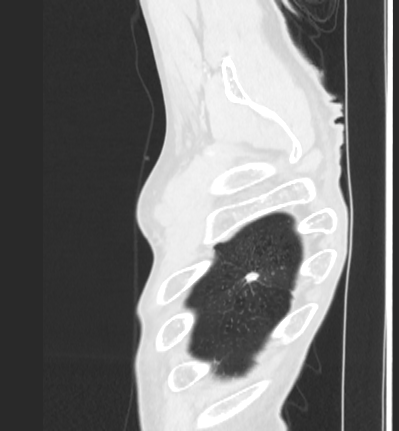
CT of the lungs, sagittal reformat, lung window (level -550, width 1400 HU).
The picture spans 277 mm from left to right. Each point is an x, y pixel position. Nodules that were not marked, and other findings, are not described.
Solid nodule in the lung, about 0.9 x 0.8 cm. It is of uniform soft-tissue density and hides the vessels within it. It lies at (251, 277).